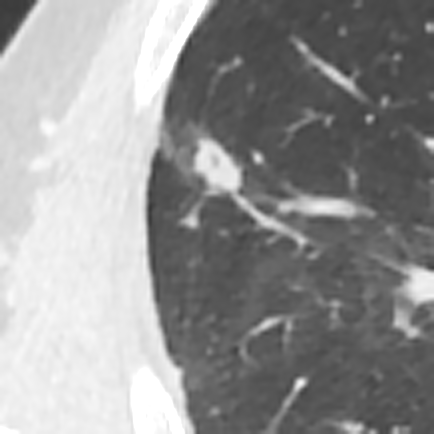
CT of the lungs, enlarged axial slice, lung window settings.
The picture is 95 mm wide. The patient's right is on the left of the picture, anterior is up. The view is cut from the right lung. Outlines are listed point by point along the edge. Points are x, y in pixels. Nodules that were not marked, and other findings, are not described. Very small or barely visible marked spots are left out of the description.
A solid nodule is seen in the right lung; it measures about 11 x 8 mm on this slice. Its outline runs through 204,148 203,168 212,182 233,189 242,176 233,152 226,147.